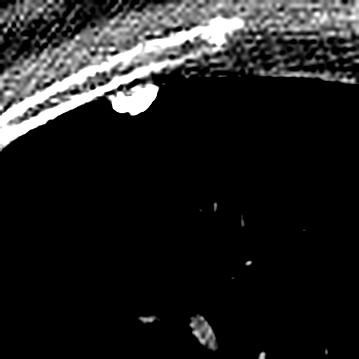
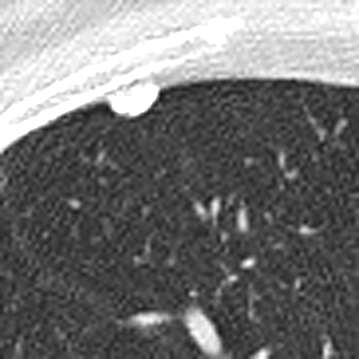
Chest CT, several views of one nodule.
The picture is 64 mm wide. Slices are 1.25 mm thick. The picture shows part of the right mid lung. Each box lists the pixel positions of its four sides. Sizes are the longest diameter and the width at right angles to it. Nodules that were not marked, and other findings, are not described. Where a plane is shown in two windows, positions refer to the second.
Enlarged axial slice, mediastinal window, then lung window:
An ovoid calcified nodule is seen in the right mid lung, against the costal pleura; it measures about 9 by 5 mm on this slice. It is much denser than soft tissue, in keeping with calcification. Its bounding box is left=108, top=87, right=157, bottom=117.
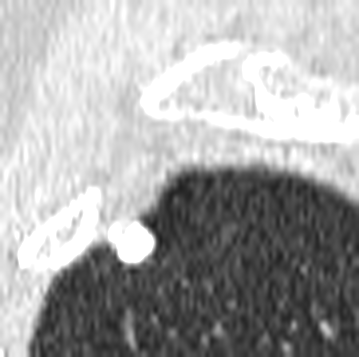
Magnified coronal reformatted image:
This plane shows a rounded calcified nodule of about 9 mm in the mid zone of the right lung. Position: left=109, top=224, right=157, bottom=265.
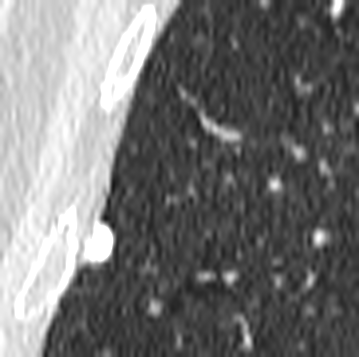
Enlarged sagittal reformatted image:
This plane shows a densely calcified nodule of about 8 by 6 mm in the right mid lung. Position: left=84, top=224, right=117, bottom=265.
Summary: Densely calcified nodule in the right mid lung. It has a volume of about 200 mm³ and a craniocaudal extent of 8 mm.